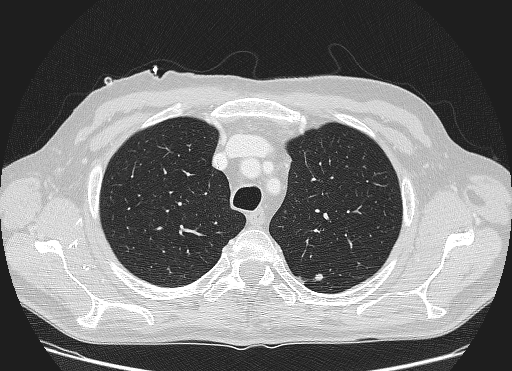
CT of the lungs, series of four axial images, cranial to caudal, lung window.
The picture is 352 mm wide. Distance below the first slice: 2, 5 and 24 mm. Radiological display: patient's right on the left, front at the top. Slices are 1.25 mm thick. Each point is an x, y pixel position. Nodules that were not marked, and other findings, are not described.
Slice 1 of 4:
Nodule in the left upper lung, posterior, close to the pleura, about 5 mm. Location on the image: (319, 277).
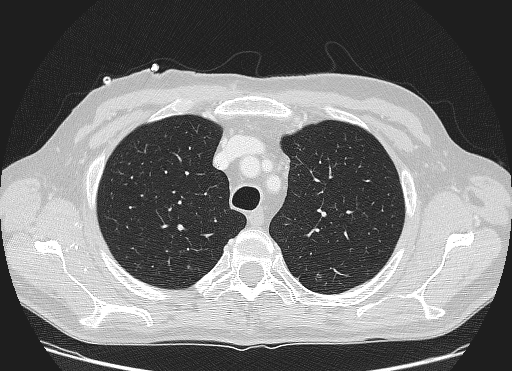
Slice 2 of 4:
A nodule is seen in the upper zone of the right lung, posterior; it measures about 3 mm on this slice. This slice passes near its upper edge. Position: (188, 267).
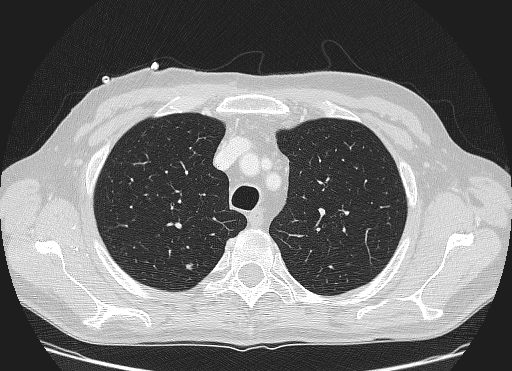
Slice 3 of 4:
Nodule in the right upper zone, posteriorly, about 6 x 4 mm. Location on the image: (190, 266).
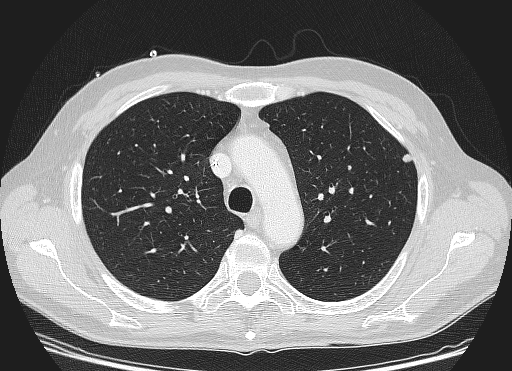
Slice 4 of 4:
There is a solid nodule in the left upper lobe, abutting the pleura, measuring about 7 mm. It lies at (407, 158).
Conclusion: Multiple pulmonary nodules in both lungs.